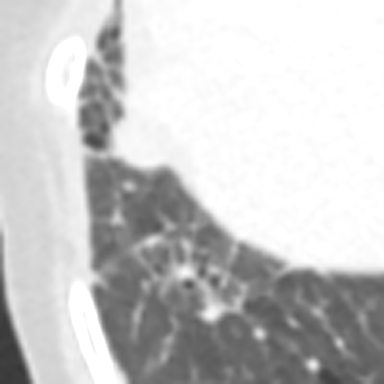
CT of the chest, magnified transverse slice, lung window.
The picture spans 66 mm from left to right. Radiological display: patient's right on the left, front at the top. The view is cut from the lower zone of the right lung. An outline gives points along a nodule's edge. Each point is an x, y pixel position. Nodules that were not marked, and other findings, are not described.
Findings: Solid lung nodule in the right lower lung, about 11 by 8 mm. Its edge follows 120,123 115,133 119,159 141,168 158,168 170,159 163,142 135,119.